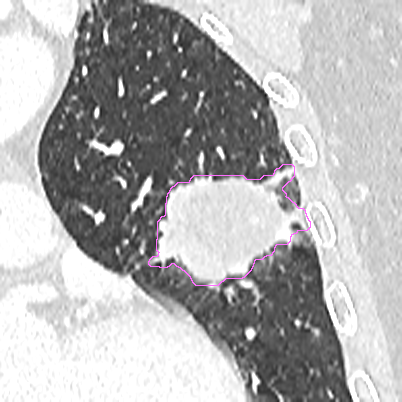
Chest CT, coronal reformatted image, magnified, lung window.
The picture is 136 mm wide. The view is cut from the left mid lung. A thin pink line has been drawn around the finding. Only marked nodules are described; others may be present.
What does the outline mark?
Irregularly shaped solid mass in the left mid zone, about 58 by 38 mm.